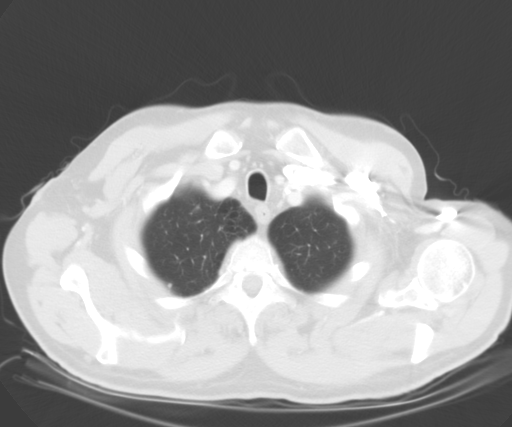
Chest CT, transverse slice, lung window (level -600, width 1600 HU).
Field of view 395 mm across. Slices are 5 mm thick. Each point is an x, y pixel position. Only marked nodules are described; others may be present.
This slice shows two pulmonary nodules. (1) 4 mm pulmonary nodule in the right upper lung, posteriorly, in contact with the chest wall pleura, at (170, 286). (2) Pulmonary nodule, 5 x 3 mm, in the right upper lung, anteriorly, at (199, 206).